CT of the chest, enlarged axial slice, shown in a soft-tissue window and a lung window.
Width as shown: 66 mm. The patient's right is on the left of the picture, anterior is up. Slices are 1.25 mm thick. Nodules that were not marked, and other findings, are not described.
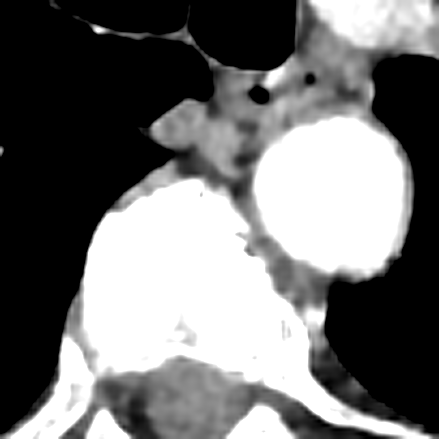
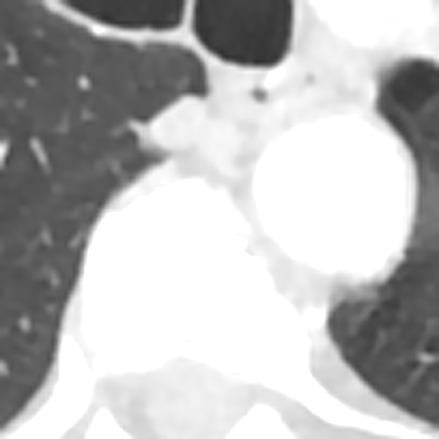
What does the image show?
A solid lesion is seen in the lung; it measures about 1.2 x 0.7 cm on this slice.